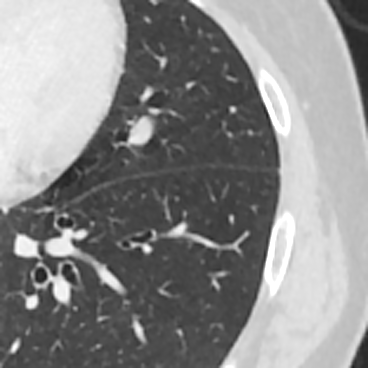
CT of the chest, seven magnified axial slices from top to bottom, lung window settings.
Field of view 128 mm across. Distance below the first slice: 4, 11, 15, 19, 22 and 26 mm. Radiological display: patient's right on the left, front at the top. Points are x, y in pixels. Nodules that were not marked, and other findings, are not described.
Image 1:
This slice shows a solid nodule of about 12 by 8 mm in the lung.
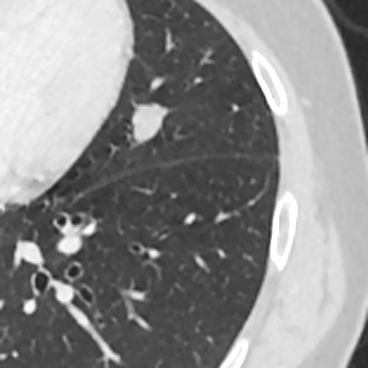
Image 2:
At this level it is about 13 by 9 mm. It is dense throughout, with no ground-glass part.
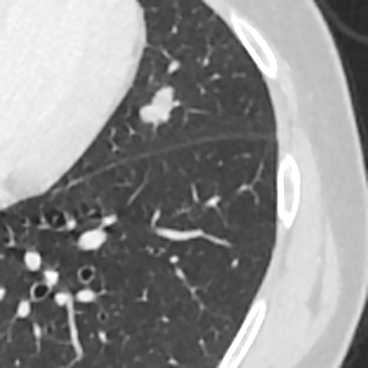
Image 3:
About 14 by 8 mm here.
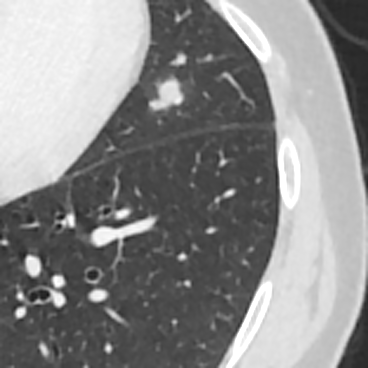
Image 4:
The nodule measures about 10 by 6 mm here. It is larger on the slices above. It lies at (170, 91).
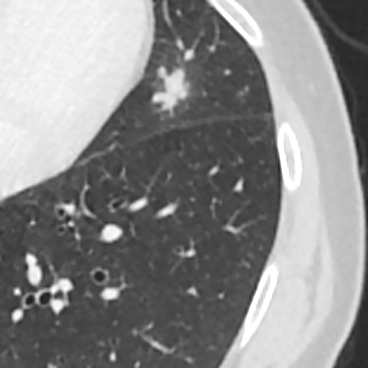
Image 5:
The nodule measures about 8 by 5 mm here. It is larger on the slices above. It lies at (176, 81).
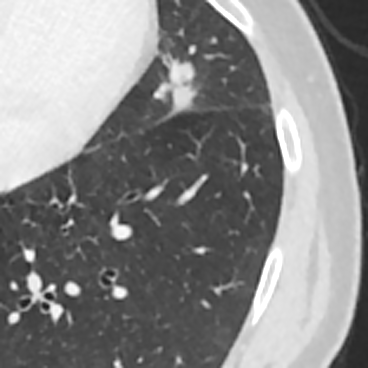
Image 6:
It measures about 15 by 8 mm on this slice.
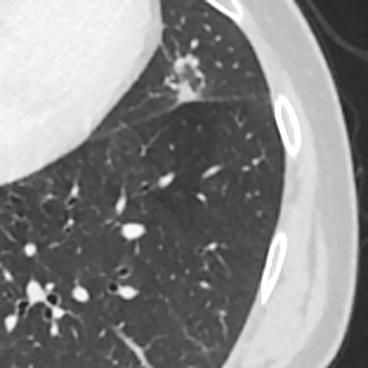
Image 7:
At this level it is about 6 by 4 mm. This slice passes near its lower edge. It lies at (186, 93).
Impression: Solid nodule in the lung. It measures 13 by 9 mm on its widest slice and 31 mm from top to bottom, volume about 1.8 mL.